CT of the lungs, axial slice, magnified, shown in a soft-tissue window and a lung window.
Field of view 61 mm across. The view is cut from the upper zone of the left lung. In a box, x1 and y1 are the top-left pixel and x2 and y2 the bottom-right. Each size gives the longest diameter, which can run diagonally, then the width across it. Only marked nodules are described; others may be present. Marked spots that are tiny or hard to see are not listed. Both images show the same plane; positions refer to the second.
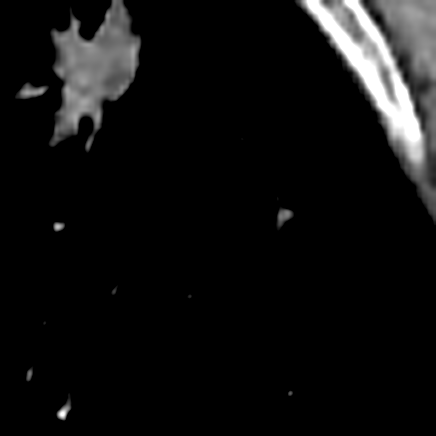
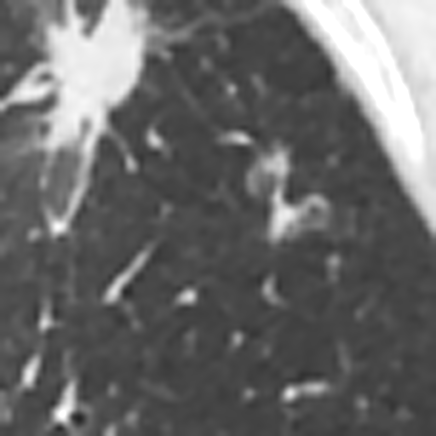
{"findings": "Lung nodule in the upper zone of the left lung, about 0.5 x 0.4 cm.", "position": "x1=260 y1=146 x2=292 y2=176."}